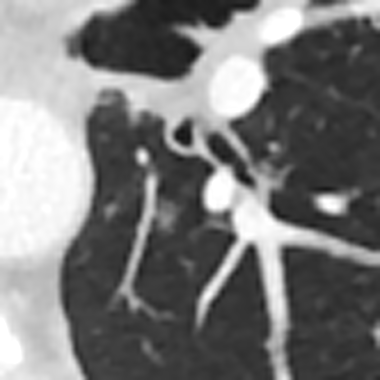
CT of the chest, targeted axial image, lung window settings.
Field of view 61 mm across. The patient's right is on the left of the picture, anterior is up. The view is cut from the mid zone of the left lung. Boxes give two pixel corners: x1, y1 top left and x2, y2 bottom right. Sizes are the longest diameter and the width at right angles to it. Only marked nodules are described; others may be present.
FINDINGS: A nodule is seen in the left mid lung, away from the chest wall; it measures about 4 mm on this slice. Location on the image: x1=160 y1=211 x2=178 y2=231.